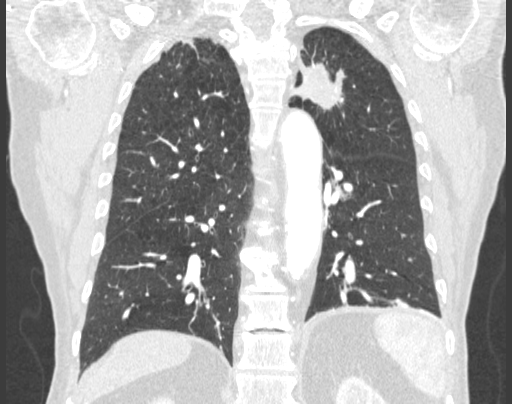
Chest CT, coronal reconstruction, lung window (level -600, width 1600 HU).
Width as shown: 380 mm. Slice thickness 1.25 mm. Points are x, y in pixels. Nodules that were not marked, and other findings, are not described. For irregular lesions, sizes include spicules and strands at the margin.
Lobulated or irregular solid mass in the left lung, about 44 by 36 mm. Location on the image: (316, 85).